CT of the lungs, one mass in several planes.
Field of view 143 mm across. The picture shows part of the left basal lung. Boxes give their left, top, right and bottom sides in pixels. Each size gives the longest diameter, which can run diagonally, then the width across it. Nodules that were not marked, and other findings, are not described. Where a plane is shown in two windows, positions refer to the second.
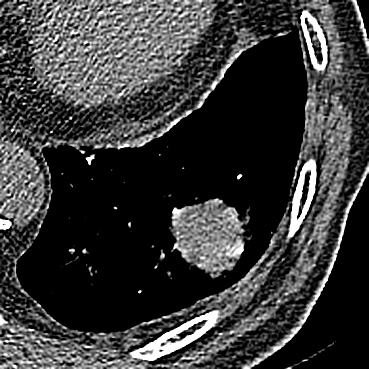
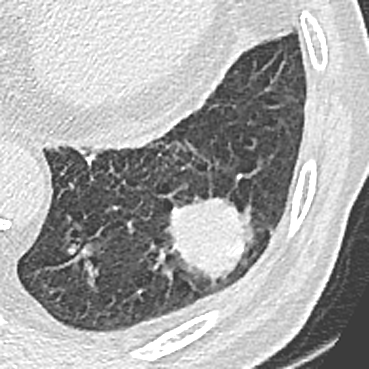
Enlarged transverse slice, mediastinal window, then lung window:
A solid mass is seen in the basal zone of the left lung; it measures about 35 by 35 mm on this slice. It is dense throughout, with no ground-glass part. On the soft-tissue window it remains visible, about 10 HU. Its bounding box is left=171, top=196, right=252, bottom=281.
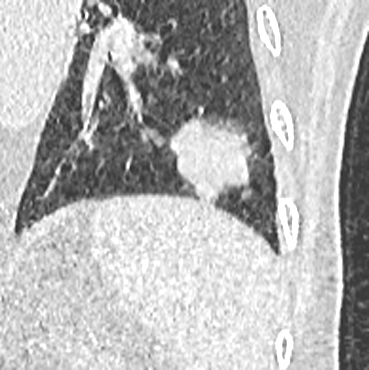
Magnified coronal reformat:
It measures about 38 by 32 mm on this plane. Position: left=167, top=114, right=252, bottom=203.
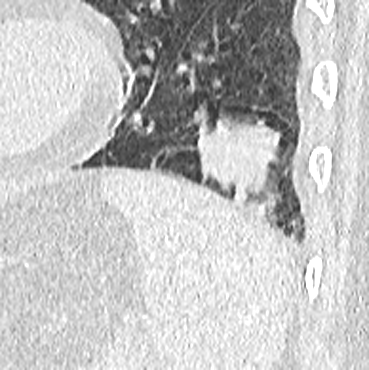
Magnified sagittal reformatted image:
At this level it is about 44 by 34 mm. Its bounding box is left=197, top=114, right=282, bottom=216.
Impression: Solid mass in the left basal zone. It has a volume of about 18 mL and a craniocaudal extent of 43 mm.